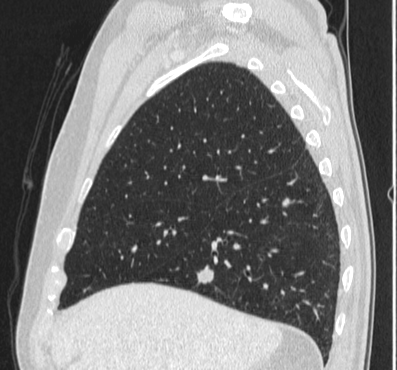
CT of the lungs, sagittal reformatted image, lung window settings.
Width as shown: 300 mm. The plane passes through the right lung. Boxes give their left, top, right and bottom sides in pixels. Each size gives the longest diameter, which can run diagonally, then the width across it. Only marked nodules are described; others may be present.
There are two pulmonary nodules on this plane. (1) Solid lung nodule, 1.4 x 1.1 cm, in the right lower lung, within left=197, top=270, right=214, bottom=282. (2) 1.0 x 0.8 cm solid lung nodule in the right mid zone, posteriorly, within left=282, top=197, right=292, bottom=208.